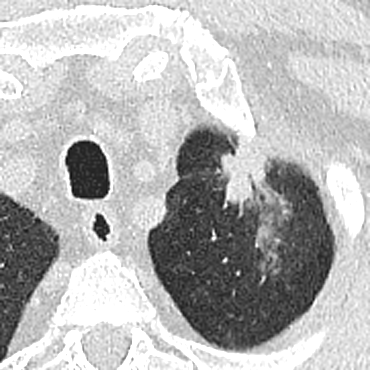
Chest CT, five enlarged axial slices from top to bottom, lung window.
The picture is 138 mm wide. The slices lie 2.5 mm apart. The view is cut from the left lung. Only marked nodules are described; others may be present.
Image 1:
A solid nodule is seen in the left lung; it measures about 2.1 x 1.6 cm on this slice.
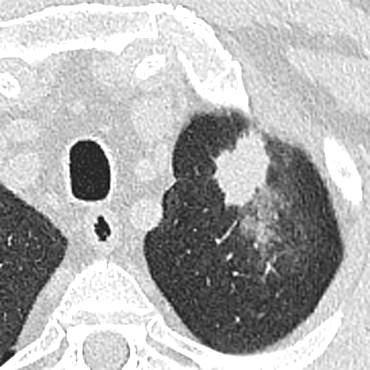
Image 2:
At this level it is about 2.7 x 2.1 cm. It is dense throughout, with no ground-glass part.
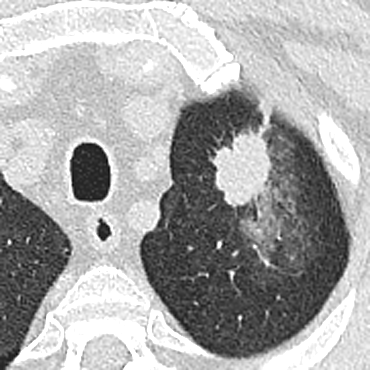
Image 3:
The nodule measures about 2.6 x 2.0 cm here.
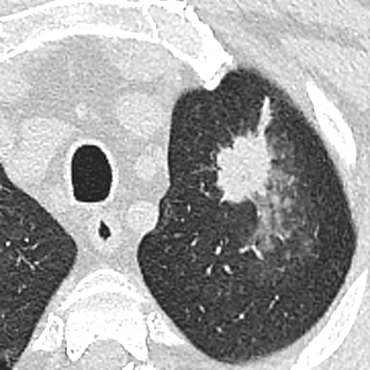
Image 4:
At this level it is about 2.7 x 2.1 cm.
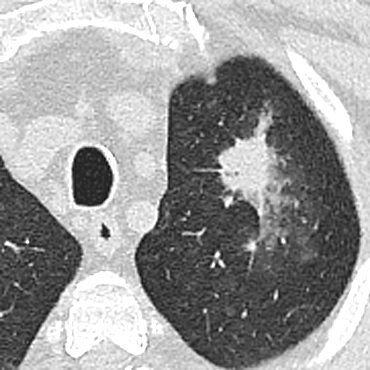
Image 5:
The nodule measures about 2.3 x 2.1 cm here.
Impression: Solid nodule in the left lung, up to 2.7 cm on these images.